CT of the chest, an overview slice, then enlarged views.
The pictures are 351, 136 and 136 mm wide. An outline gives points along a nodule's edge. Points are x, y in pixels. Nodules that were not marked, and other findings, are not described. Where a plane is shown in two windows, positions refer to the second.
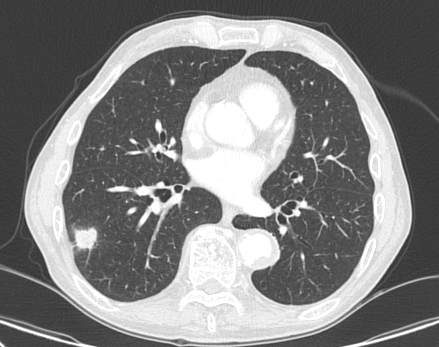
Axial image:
This slice shows a solid nodule of about 2.3 x 2.1 cm in the right lung, posterior. Its edge follows (97, 231) (94, 228) (76, 230) (73, 240) (75, 244) (75, 248) (88, 248) (91, 251) (98, 239).
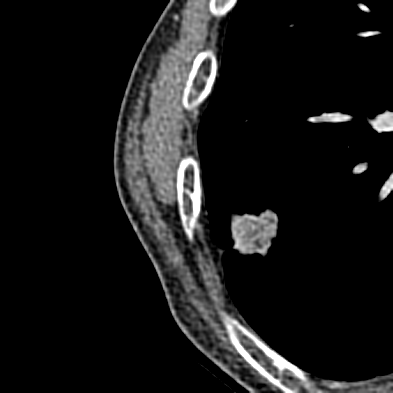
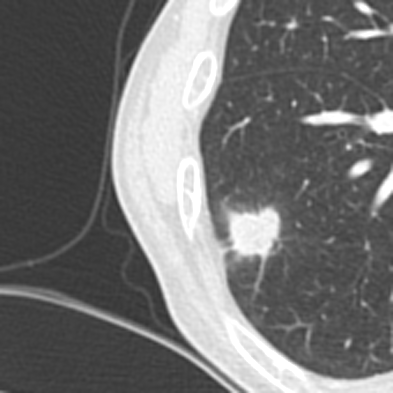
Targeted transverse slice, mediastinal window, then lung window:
Solid nodule in the right lung, about 2.3 x 2.1 cm. On the soft-tissue window it remains visible, about 30 HU. Outline: (281, 216) (273, 208) (232, 213) (225, 236) (229, 255) (260, 256) (267, 262) (281, 241).
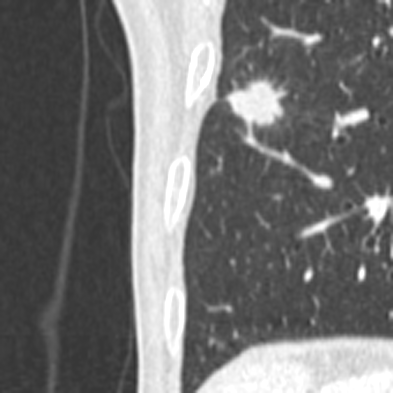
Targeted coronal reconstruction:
This plane shows a solid nodule of about 2.0 x 1.6 cm in the right lung. Outline: (229, 98) (231, 108) (246, 123) (271, 123) (284, 112) (282, 96) (274, 85) (259, 78).
Summary: Solid nodule in the right lung. It is 2.3 x 2.1 cm at its widest and spans 16 mm craniocaudally.